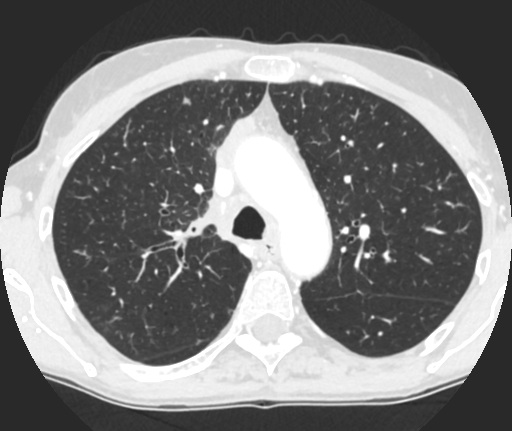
CT of the chest, contrast-enhanced, transverse slice, lung window settings.
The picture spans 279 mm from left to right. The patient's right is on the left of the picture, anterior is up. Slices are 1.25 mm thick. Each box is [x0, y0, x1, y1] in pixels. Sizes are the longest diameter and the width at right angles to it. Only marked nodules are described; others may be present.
This slice shows a nodule of about 0.4 x 0.3 cm in the right upper zone, anteriorly, close to the pleura. Distance to the pleura is about 9 mm. Location on the image: [184, 99, 191, 104].